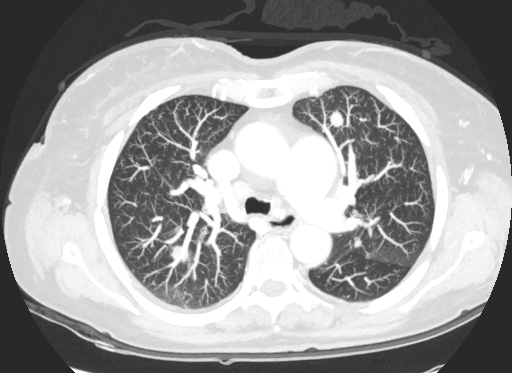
CT of the chest, contrast-enhanced, axial maximum intensity projection, 9 mm slab, lung window settings.
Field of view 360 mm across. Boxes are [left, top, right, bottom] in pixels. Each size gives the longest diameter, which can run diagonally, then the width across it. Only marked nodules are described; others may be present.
Description: Three nodules are seen on this projection. (1) 15 by 14 mm solid nodule in the right lung, posterior, within [171, 244, 189, 263]. (2) 12 by 10 mm solid nodule in the left upper lobe, anterior, within [330, 111, 344, 128]. (3) Nodule, 8 mm, in the left upper lung, posteriorly, within [354, 238, 362, 249].
Conclusion: Three pulmonary nodules in both lungs, the largest 15 mm on this projection.